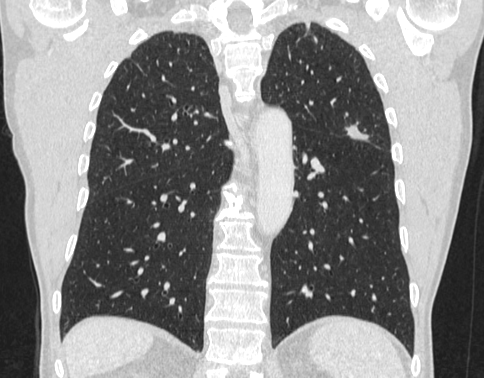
CT of the chest, contrast-enhanced, coronal reconstruction, lung window settings.
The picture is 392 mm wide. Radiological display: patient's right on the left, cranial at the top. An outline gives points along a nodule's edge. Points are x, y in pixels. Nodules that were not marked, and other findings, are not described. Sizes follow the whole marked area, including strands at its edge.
FINDINGS: This plane shows at least two nodules. (1) 7 x 5 mm solid nodule in the apical zone of the left lung, at (308, 23). (2) 22 x 13 mm irregular nodule or cluster of touching nodules in the left lung, outline 345,126 345,130 347,131 347,136 354,140 368,140 369,135 364,135 361,131 359,131 357,124 349,127.
Impression: Multiple pulmonary nodules in the left lung, up to 22 mm here.